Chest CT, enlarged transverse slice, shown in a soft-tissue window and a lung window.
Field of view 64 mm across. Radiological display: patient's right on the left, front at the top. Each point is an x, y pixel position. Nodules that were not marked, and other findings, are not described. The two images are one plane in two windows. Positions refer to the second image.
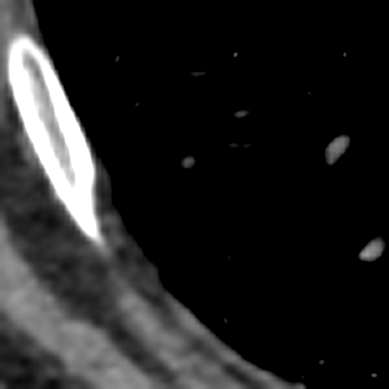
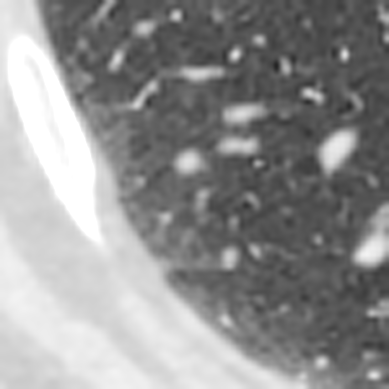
FINDINGS: This slice shows a nodule of about 0.6 x 0.4 cm in the lung, subpleural. Location on the image: (191, 164).
IMPRESSION: Nodule in the lung, 0.5 cm in average diameter.